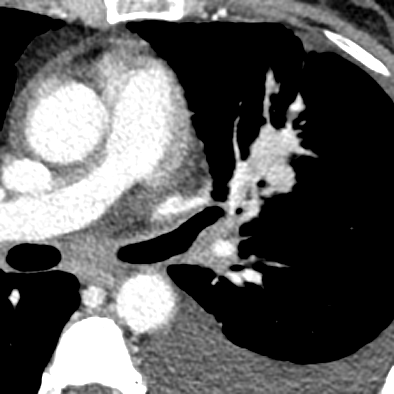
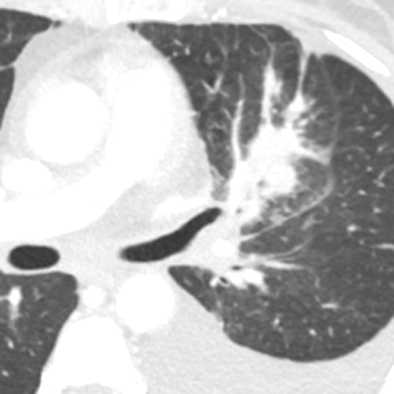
CT of the chest, magnified axial image, mediastinal window, then lung window.
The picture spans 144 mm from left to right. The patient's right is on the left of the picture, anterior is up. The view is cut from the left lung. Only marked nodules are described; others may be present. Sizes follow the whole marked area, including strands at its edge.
- Findings: An irregularly shaped solid mass is seen in the left lung; it measures about 53 by 32 mm on this slice.
- Appearance: On the soft-tissue window it remains visible, about 110 HU.
- Impression: 53 mm solid mass in the left lung.